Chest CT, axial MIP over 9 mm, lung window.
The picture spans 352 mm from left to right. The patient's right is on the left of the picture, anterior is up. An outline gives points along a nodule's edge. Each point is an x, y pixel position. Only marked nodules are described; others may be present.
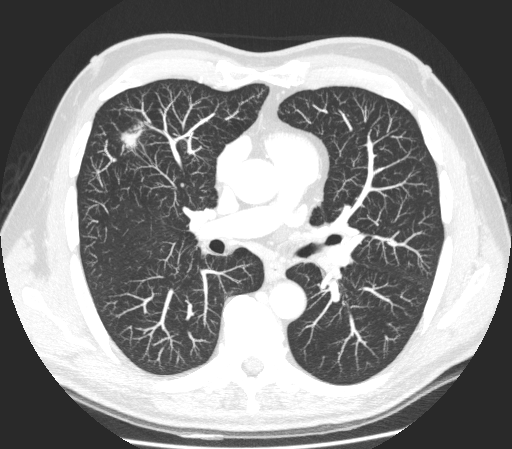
- Findings: Solid pulmonary nodule in the right mid lung, anteriorly, about 15 x 14 mm.
- Position: Its outline runs through 125,132 122,134 122,140 126,147 133,151 137,145 136,139 139,137 140,132 136,134.
- Impression: 15 mm solid pulmonary nodule in the mid zone of the right lung.